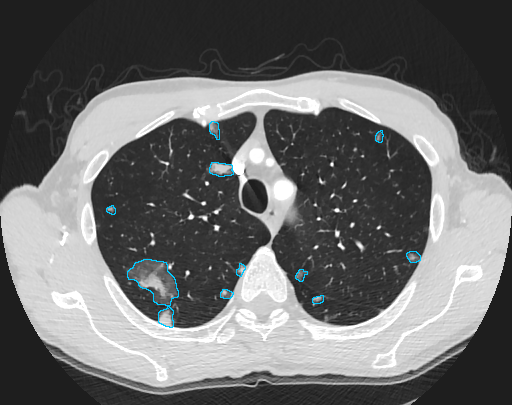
CT of the lungs with intravenous contrast, axial image through the upper lungs, lung window settings.
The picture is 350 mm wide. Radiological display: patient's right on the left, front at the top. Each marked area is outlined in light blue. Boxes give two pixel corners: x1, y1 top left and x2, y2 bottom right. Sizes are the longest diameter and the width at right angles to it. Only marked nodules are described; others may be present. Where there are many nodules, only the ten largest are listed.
On this image: This slice shows at least 11 lesions. (1) 3.7 x 2.7 cm part-solid mass in the right upper zone, posterior, within x1=128 y1=260 x2=177 y2=304. (2) 1.4 x 1.0 cm nodule in the upper zone of the right lung, posteriorly, abutting the pleura, within x1=159 y1=307 x2=172 y2=326. (3) 1.2 x 0.6 cm nodule in the upper zone of the right lung, anterior, within x1=210 y1=122 x2=218 y2=138. (4) Nodule, 1.6 x 0.9 cm, in the right upper zone, anteriorly, within x1=210 y1=163 x2=232 y2=175. (5) 0.8 x 0.6 cm nodule in the right upper zone, posterior, against the mediastinum or hilum, within x1=221 y1=290 x2=232 y2=297. (6) Irregular nodule or cluster of touching nodules, 0.7 x 0.5 cm, in the upper zone of the right lung, posteriorly, abutting the mediastinal or hilar structures, within x1=237 y1=264 x2=244 y2=275. (7) 0.8 x 0.7 cm cluster of touching nodules or irregular nodule in the upper zone of the left lung, posteriorly, within x1=296 y1=270 x2=306 y2=280. (8) Nodule, 0.7 x 0.4 cm, in the left upper zone, posteriorly, within x1=313 y1=296 x2=322 y2=302. (9) 0.7 x 0.4 cm nodule in the left upper lung, anteriorly, peripheral, within x1=376 y1=131 x2=382 y2=141. (10) 0.9 x 0.7 cm nodule in the upper zone of the left lung, against the costal pleura, within x1=407 y1=252 x2=419 y2=261.
Conclusion: Multiple pulmonary lesions in both lungs, up to 3.7 cm here.